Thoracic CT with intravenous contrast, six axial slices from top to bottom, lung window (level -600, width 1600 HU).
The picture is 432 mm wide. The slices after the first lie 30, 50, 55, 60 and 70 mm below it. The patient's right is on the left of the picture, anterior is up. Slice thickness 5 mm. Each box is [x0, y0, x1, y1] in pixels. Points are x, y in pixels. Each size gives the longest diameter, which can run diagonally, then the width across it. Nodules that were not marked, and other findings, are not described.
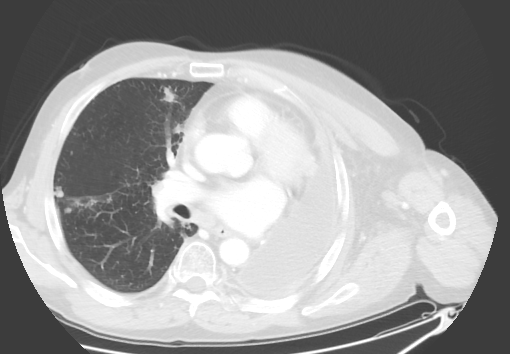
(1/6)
This slice shows three pulmonary nodules. (1) 10 by 7 mm pulmonary nodule in the right lung, abutting the pleura, within [56, 187, 63, 198]. (2) 6 mm pulmonary nodule in the right lung, subpleural, within [65, 208, 71, 214]. (3) 15 by 10 mm solid pulmonary nodule, anterior, within [164, 87, 175, 102].
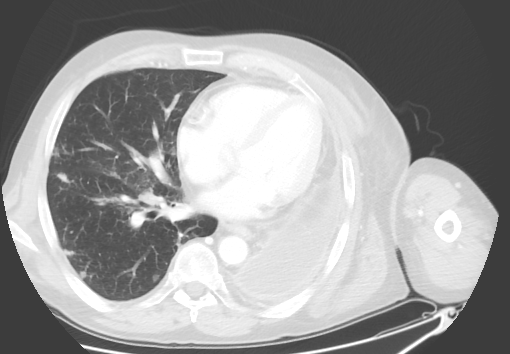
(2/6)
There are two pulmonary nodules on this slice. (1) 7 mm pulmonary nodule in the right lung, posterior, in contact with the chest wall pleura, within [80, 271, 86, 279]. (2) 6 mm pulmonary nodule, posteriorly, within [153, 275, 159, 281].
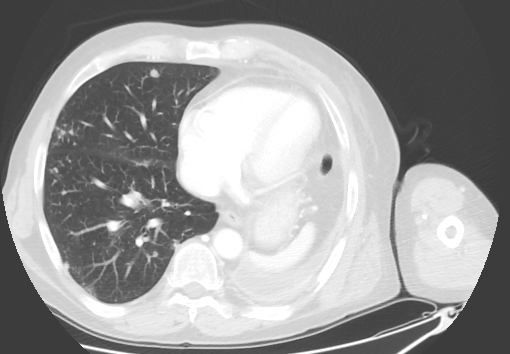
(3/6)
There are three pulmonary nodules on this slice. (1) 6 by 4 mm solid pulmonary nodule in the right lung, posteriorly, at (68, 266). (2) Pulmonary nodule, 10 by 8 mm, anteriorly, peripheral, within [150, 69, 160, 78]. (3) 8 by 5 mm pulmonary nodule, posteriorly, at (176, 244).
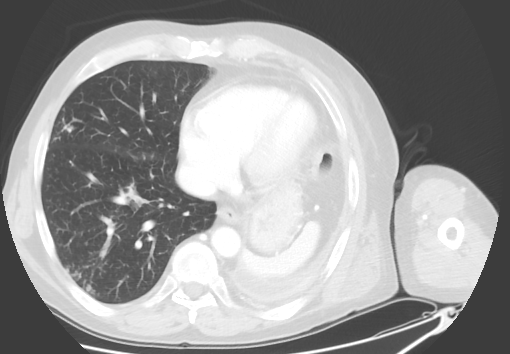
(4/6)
Oval pulmonary nodule in the right lung, posteriorly, in contact with the chest wall pleura, about 7 by 5 mm. Position: (88, 288).
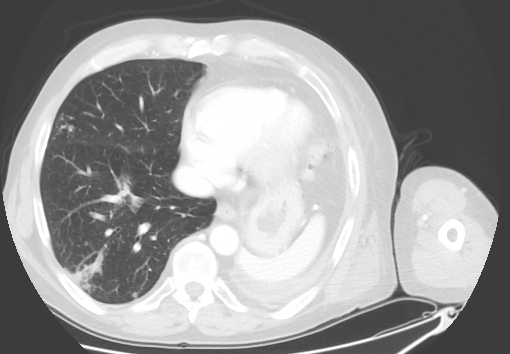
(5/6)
There are four pulmonary nodules on this slice. (1) 4 mm pulmonary nodule in the right lung, anteriorly, at (71, 127). (2) 2 mm pulmonary nodule in the right lung, posterior, away from the chest wall, at (78, 245). (3) Pulmonary nodule, 4 mm, in the right lung, posteriorly, away from the chest wall, at (86, 243). (4) 6 mm pulmonary nodule, posterior, against the costal pleura, within [132, 293, 138, 298].
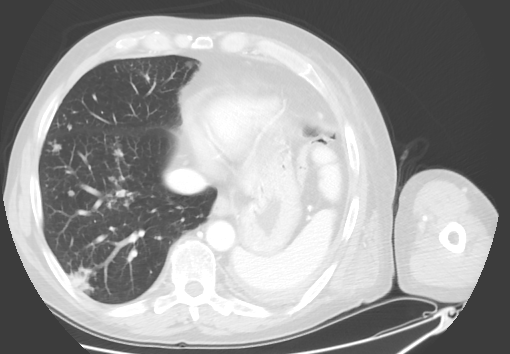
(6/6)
This slice shows three pulmonary nodules. (1) Pulmonary nodule, 10 by 6 mm, in the right lung, close to the pleura, within [52, 144, 62, 152]. (2) 7 by 5 mm pulmonary nodule in the right lung, away from the chest wall, within [69, 190, 75, 196]. (3) 25 by 19 mm solid pulmonary nodule in the right lung, posteriorly, against the costal pleura, within [69, 269, 94, 291].
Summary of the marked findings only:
Multiple pulmonary nodules.